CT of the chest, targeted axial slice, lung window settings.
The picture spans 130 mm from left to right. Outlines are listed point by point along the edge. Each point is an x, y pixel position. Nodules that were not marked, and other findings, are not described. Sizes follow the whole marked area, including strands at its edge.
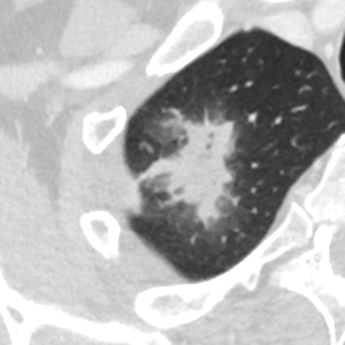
Description: Solid mass in the lung, about 53 by 40 mm. Outline: (177, 115) (171, 125) (187, 142) (128, 174) (126, 215) (140, 215) (141, 181) (167, 177) (169, 195) (199, 205) (206, 228) (218, 219) (233, 125).